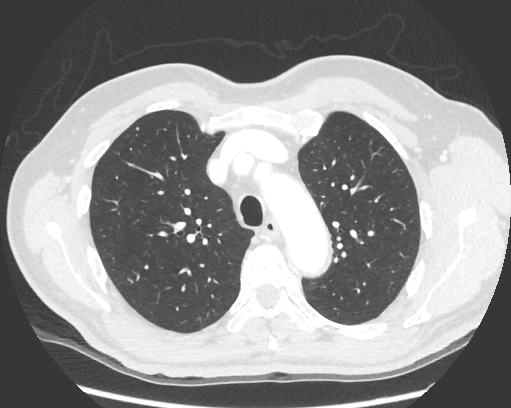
CT of the lungs, transverse slice, lung window settings.
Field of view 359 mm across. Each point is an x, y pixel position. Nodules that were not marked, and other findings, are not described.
FINDINGS: This slice shows a nodule of about 3 mm in the right upper lung, anteriorly, peripheral. It lies about 4 mm from the chest wall pleura. Location on the image: (137, 129).
IMPRESSION: Nodule in the right upper lung, 3 mm in average diameter.